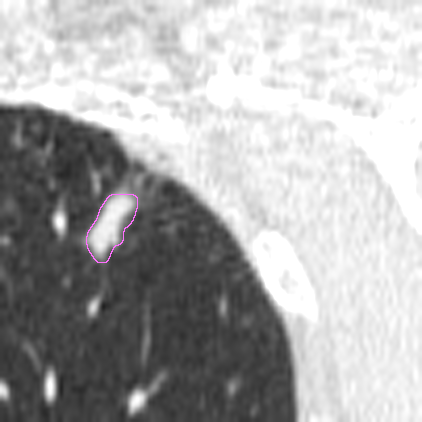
CT of the lungs, magnified coronal reformat, lung window settings.
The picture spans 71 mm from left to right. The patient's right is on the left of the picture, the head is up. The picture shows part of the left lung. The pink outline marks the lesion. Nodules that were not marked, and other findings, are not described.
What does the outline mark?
Solid pulmonary nodule in the left lung, about 12 by 6 mm.
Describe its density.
It is dense throughout, with no ground-glass part.